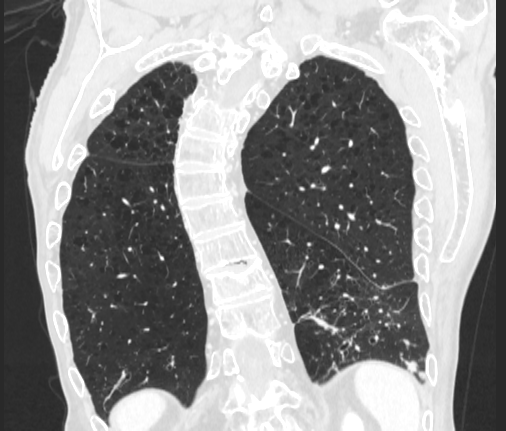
Thoracic CT with intravenous contrast, coronal reformat, lung window settings.
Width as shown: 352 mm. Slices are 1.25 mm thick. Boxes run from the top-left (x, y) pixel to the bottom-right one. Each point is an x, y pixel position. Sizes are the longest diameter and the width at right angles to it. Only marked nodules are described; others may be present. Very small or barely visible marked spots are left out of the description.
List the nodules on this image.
This plane shows at least two nodules. (1) Solid nodule, 11 by 8 mm, in the left lung, within (405, 361) to (417, 371). (2) Solid nodule, 6 mm, in the left lung, at (422, 374).